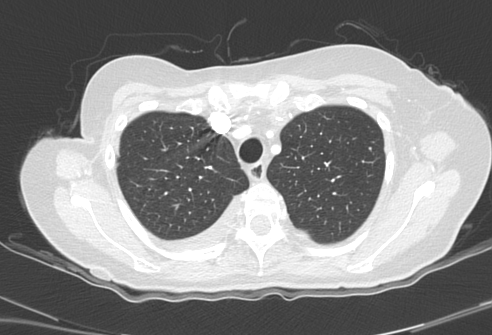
Chest CT, six axial slices from top to bottom, lung window (level -600, width 1500 HU).
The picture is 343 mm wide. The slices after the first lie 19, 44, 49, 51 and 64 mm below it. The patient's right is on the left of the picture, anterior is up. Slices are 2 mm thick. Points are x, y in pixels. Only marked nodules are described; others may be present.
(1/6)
There is a lung nodule in the left upper zone, subpleural, measuring about 3 mm. Location on the image: (370, 148).
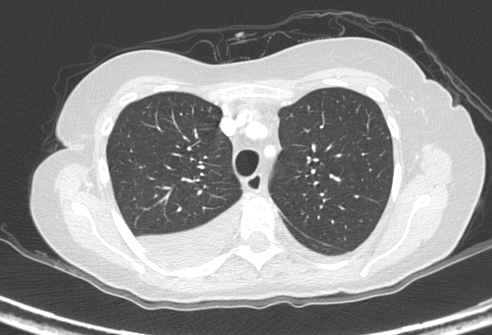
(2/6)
This slice shows a lung nodule of about 3 mm in the upper zone of the left lung, in contact with the chest wall pleura. Location on the image: (388, 138).
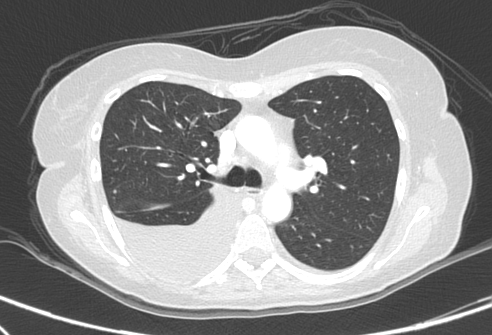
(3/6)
A lung nodule is seen in the right lung, posterior, close to the pleura; it measures about 3 mm on this slice. Location on the image: (115, 191).
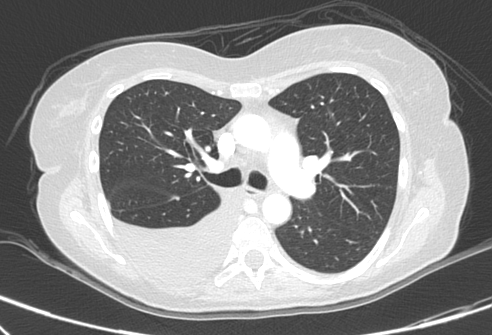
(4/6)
There is a lung nodule in the right lung, posteriorly, surrounded by aerated lung, measuring about 4 mm. Position: (178, 198).
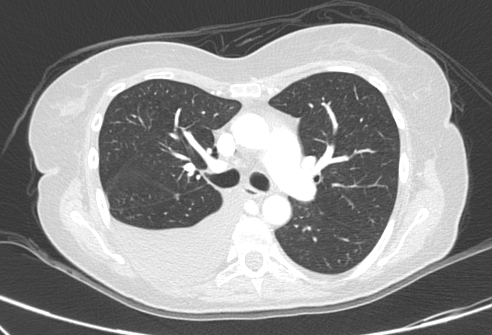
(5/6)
This slice shows a lung nodule of about 5 x 3 mm in the right lung, posteriorly, surrounded by aerated lung. Location on the image: (177, 196).
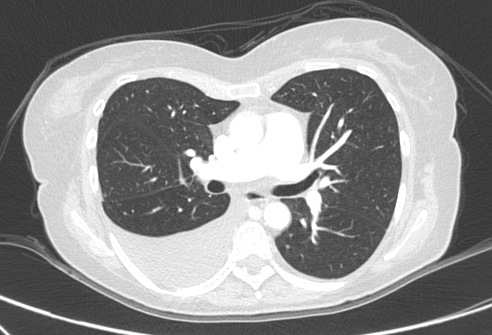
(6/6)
A lung nodule is seen in the right lung, posteriorly; it measures about 3 mm on this slice. Location on the image: (105, 196).
Conclusion: Multiple pulmonary nodules in both lungs.